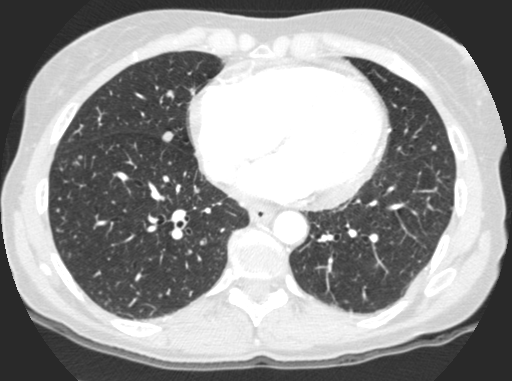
Thoracic CT with intravenous contrast, an overview slice, then enlarged views.
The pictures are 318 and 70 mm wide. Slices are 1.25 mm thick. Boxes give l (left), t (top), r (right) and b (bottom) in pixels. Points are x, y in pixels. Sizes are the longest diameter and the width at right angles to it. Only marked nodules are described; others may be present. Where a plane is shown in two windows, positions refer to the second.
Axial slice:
There are two pulmonary nodules on this slice. (1) 8 mm solid pulmonary nodule in the lower zone of the right lung, surrounded by aerated lung, within l=161, t=133, r=173, b=142. (2) 4 mm pulmonary nodule in the lower zone of the left lung, close to the pleura, at (434, 148).
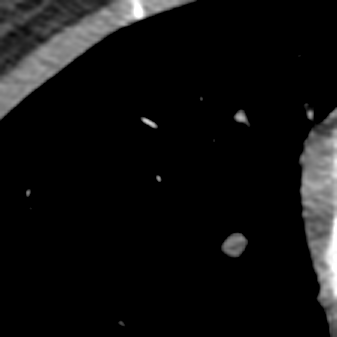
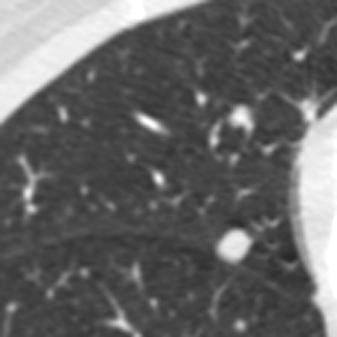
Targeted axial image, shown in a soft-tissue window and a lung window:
This slice shows a solid pulmonary nodule of about 8 mm in the lower zone of the right lung, surrounded by aerated lung. It lies within l=214, t=235, r=252, b=264.
Impression: Multiple pulmonary nodules in both lungs.